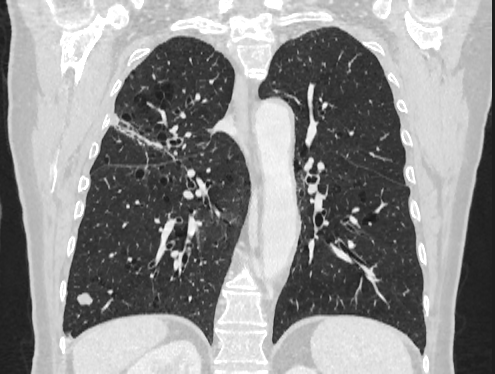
CT of the lungs, contrast-enhanced, coronal reformatted image, lung window.
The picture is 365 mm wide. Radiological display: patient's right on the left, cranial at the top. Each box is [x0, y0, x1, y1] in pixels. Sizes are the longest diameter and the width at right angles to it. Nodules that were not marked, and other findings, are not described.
{"findings": "There is a solid pulmonary nodule in the right lower lobe, measuring about 1.0 x 0.9 cm.", "position": "It lies within [80, 293, 91, 304].", "impression": "Solid pulmonary nodule in the right lower lobe, 1.0 cm."}